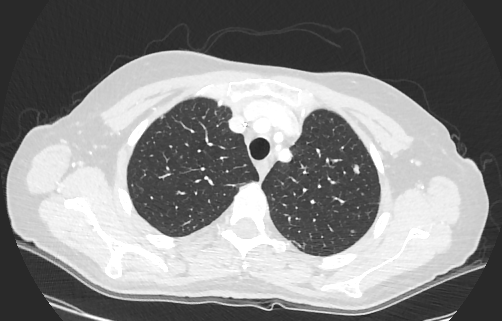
Chest CT with intravenous contrast, series of six axial images, cranial to caudal, lung window settings.
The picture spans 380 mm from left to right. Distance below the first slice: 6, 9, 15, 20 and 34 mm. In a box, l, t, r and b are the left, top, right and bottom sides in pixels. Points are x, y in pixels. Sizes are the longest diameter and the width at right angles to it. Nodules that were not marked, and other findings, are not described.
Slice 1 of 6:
Three nodules are seen on this slice. (1) Nodule, 3 mm, in the right upper zone, at (182, 157). (2) Nodule, 4 mm, in the left upper lung, posteriorly, subpleural, at (352, 231). (3) Nodule, 8 by 5 mm, in the left upper lung, within l=353, t=165, r=360, b=174.
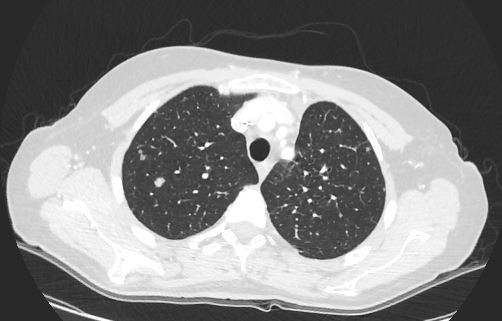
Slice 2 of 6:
This slice shows at least four nodules. (1) 9 by 5 mm cluster of touching nodules or irregular nodule in the right upper lung, close to the pleura, within l=139, t=150, r=146, b=161. (2) Nodule, 11 by 8 mm, in the upper zone of the right lung, away from the chest wall, within l=154, t=177, r=166, b=189. (3) 4 mm nodule in the left upper lung, posteriorly, at (341, 216). (4) Nodule, 4 mm, in the left upper lung, anteriorly, at (368, 149).
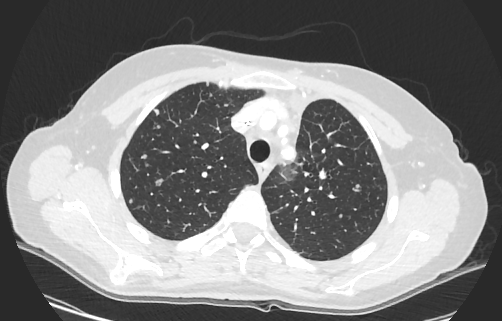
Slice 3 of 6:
There are eight pulmonary nodules on this slice. (1) Nodule, 4 mm, in the right upper lung, posterior, close to the pleura, at (131, 201). (2) 5 mm nodule in the right upper zone, at (145, 156). (3) 3 mm nodule in the right upper lung, at (148, 166). (4) 6 by 4 mm nodule in the right upper zone, anterior, in contact with the chest wall pleura, at (157, 112). (5) 4 mm nodule in the right upper zone, anteriorly, at (159, 127). (6) Nodule, 7 mm, in the upper zone of the right lung, within l=155, t=179, r=164, b=186. (7) 4 mm nodule in the upper zone of the left lung, posterior, away from the chest wall, at (341, 216). (8) 3 mm nodule in the left upper lung, surrounded by aerated lung, at (358, 186).
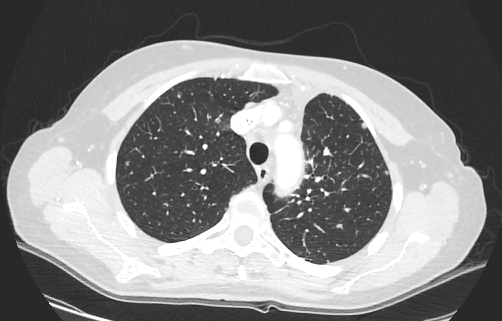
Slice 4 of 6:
There are five pulmonary nodules on this slice. (1) 4 mm nodule in the right upper lung, subpleural, at (128, 162). (2) 4 mm nodule in the right upper lung, anteriorly, peripheral, at (179, 96). (3) Nodule, 5 mm, in the upper zone of the right lung, anteriorly, within l=215, t=118, r=221, b=123. (4) Nodule, 6 by 4 mm, in the left upper zone, anteriorly, against the costal pleura, at (364, 125). (5) 4 mm nodule in the upper zone of the left lung, abutting the pleura, at (387, 173).
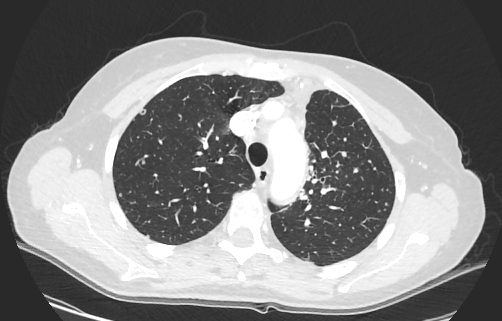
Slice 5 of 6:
This slice shows six pulmonary nodules. (1) Nodule, 4 mm, in the right upper zone, against the costal pleura, at (120, 195). (2) Nodule, 4 mm, in the right upper lung, surrounded by aerated lung, at (143, 162). (3) Nodule, 6 mm, in the right upper lung, anterior, in contact with the chest wall pleura, within l=140, t=109, r=147, b=115. (4) 4 mm nodule in the right upper lung, posteriorly, against the costal pleura, at (149, 236). (5) 4 mm nodule in the left upper zone, close to the pleura, at (379, 211). (6) Nodule, 3 mm, in the left upper lung, close to the pleura, at (386, 204).
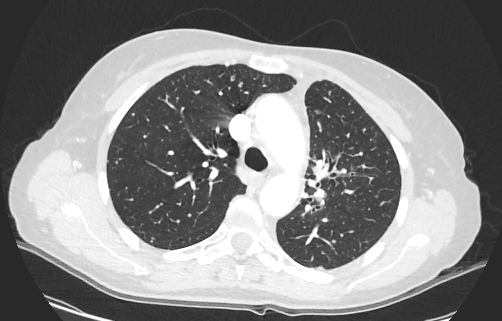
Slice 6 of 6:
Eight nodules are seen on this slice. (1) 5 mm nodule in the upper zone of the right lung, peripheral, at (117, 162). (2) Nodule, 4 mm, in the upper zone of the right lung, anterior, peripheral, at (134, 115). (3) 4 mm nodule in the right upper lung, posterior, abutting the pleura, at (152, 241). (4) Nodule, 3 mm, in the right upper zone, posterior, at (178, 221). (5) 4 mm nodule in the upper zone of the right lung, posteriorly, away from the chest wall, at (189, 216). (6) 5 mm nodule in the right upper lung, anteriorly, close to the pleura, at (233, 77). (7) Nodule, 4 mm, anterior, at (241, 84). (8) Nodule, 4 mm, in the left upper lung, posterior, surrounded by aerated lung, at (334, 242).
IMPRESSION: These slices show multiple nodules in both lungs.